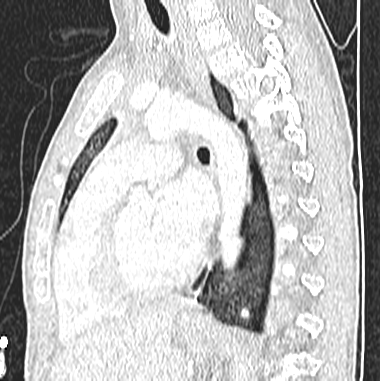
Thoracic CT, contrast-enhanced, sagittal reformatted image, lung window settings.
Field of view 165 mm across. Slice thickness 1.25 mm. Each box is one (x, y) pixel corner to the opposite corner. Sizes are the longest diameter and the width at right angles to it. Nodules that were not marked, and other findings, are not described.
- Findings: A nodule is seen in the lung, posteriorly; it measures about 4 mm on this plane.
- Position: (242, 309) to (249, 316).
- Impression: Nodule in the lung, 4 mm.